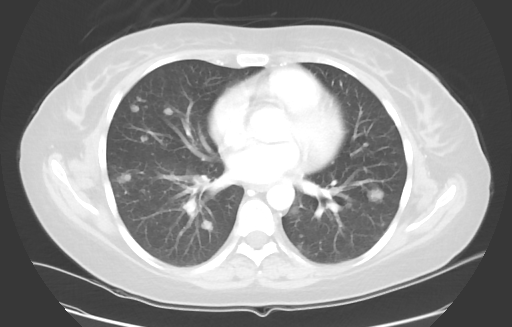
Thoracic CT, five axial slices from top to bottom, lung window settings.
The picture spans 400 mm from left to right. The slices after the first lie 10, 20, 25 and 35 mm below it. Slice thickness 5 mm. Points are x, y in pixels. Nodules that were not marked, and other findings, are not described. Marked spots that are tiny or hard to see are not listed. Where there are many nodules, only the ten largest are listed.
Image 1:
This slice shows at least 12 nodules. (1) 11 by 8 mm nodule in the right lung, peripheral, at (124, 178). (2) 8 mm nodule in the right lower lung, anterior, peripheral, at (134, 109). (3) Nodule, 8 by 4 mm, in the right lower lung, anterior, peripheral, at (140, 99). (4) 6 mm nodule in the right lower zone, away from the chest wall, at (144, 138). (5) Nodule, 9 mm, in the right lower zone, anterior, away from the chest wall, at (169, 112). (6) Nodule, 11 by 8 mm, posteriorly, away from the chest wall, at (207, 225). (7) Cluster of touching nodules or irregular nodule, 14 by 7 mm, in the left lung, posteriorly, at (301, 244). (8) Nodule, 4 mm, in the left lung, posteriorly, peripheral, at (320, 248). (9) 7 mm nodule in the left lung, surrounded by aerated lung, at (349, 205). (10) 14 by 13 mm solid nodule in the left lung, at (376, 195).
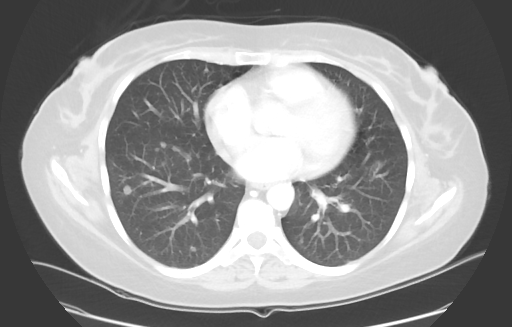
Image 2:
There are six pulmonary nodules on this slice. (1) 8 mm nodule in the lower zone of the right lung, at (127, 189). (2) Nodule, 4 mm, in the right lower zone, away from the chest wall, at (156, 150). (3) 6 mm nodule in the basal zone of the right lung, away from the chest wall, at (163, 143). (4) 7 by 5 mm nodule in the basal zone of the right lung, away from the chest wall, at (177, 149). (5) 6 by 4 mm nodule in the lower zone of the right lung, posteriorly, close to the pleura, at (193, 250). (6) 5 mm nodule in the right basal zone, anteriorly, close to the pleura, at (207, 70).
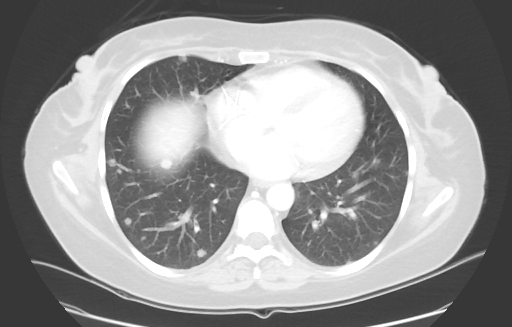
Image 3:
This slice shows ten pulmonary nodules. (1) Nodule, 7 mm, in the right basal lung, at (113, 162). (2) 5 mm nodule in the basal zone of the right lung, close to the pleura, at (119, 170). (3) 7 mm nodule in the basal zone of the right lung, posterior, subpleural, at (127, 220). (4) 5 mm nodule in the basal zone of the right lung, at (139, 171). (5) 5 mm nodule in the right basal zone, posteriorly, subpleural, at (144, 238). (6) Nodule, 10 by 8 mm, in the basal zone of the right lung, at (165, 164). (7) 8 mm nodule in the right basal zone, anterior, in contact with the chest wall pleura, at (183, 60). (8) Nodule, 8 by 6 mm, in the basal zone of the right lung, posteriorly, peripheral, at (201, 253). (9) 6 mm nodule in the left lower lung, away from the chest wall, at (355, 174). (10) 5 by 2 mm nodule in the left lower zone, posterior, against the costal pleura, at (375, 243).
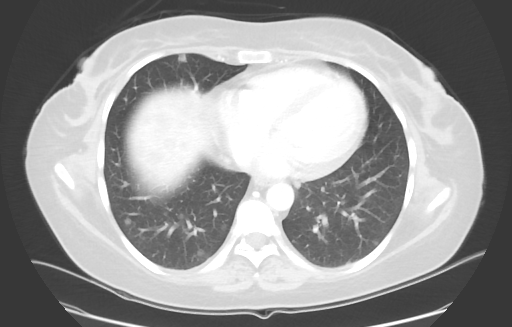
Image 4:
Six nodules are seen on this slice. (1) 5 mm nodule in the right basal zone, at (124, 183). (2) Nodule, 6 mm, in the basal zone of the right lung, posteriorly, at (128, 221). (3) Nodule, 7 mm, in the basal zone of the right lung, anterior, against the costal pleura, at (182, 58). (4) 7 mm nodule in the right basal lung, posteriorly, subpleural, at (201, 253). (5) Nodule, 10 by 6 mm, in the basal zone of the left lung, at (295, 182). (6) 6 by 4 mm nodule in the left basal lung, at (323, 187).
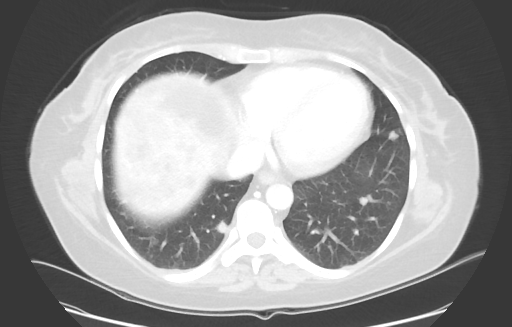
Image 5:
This slice shows three pulmonary nodules. (1) Solid nodule, 11 by 10 mm, in the basal zone of the right lung, posterior, at (222, 228). (2) Nodule, 8 mm, in the basal zone of the left lung, surrounded by aerated lung, at (363, 201). (3) Nodule, 10 by 10 mm, in the basal zone of the left lung, peripheral, at (394, 136).
Conclusion: These slices show multiple nodules in both lungs.